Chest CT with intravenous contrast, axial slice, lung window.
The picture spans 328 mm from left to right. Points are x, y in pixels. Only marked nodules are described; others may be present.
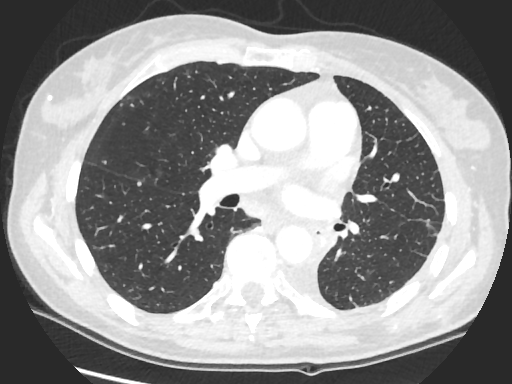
Four nodules are seen on this slice. (1) 3 mm lung nodule in the mid zone of the right lung, at (105, 162). (2) 3 mm lung nodule in the right mid zone, anteriorly, peripheral, at (122, 104). (3) Lung nodule, 2 mm, in the right mid zone, anterior, at (123, 124). (4) Lung nodule, 4 mm, in the mid zone of the right lung, away from the chest wall, at (139, 184).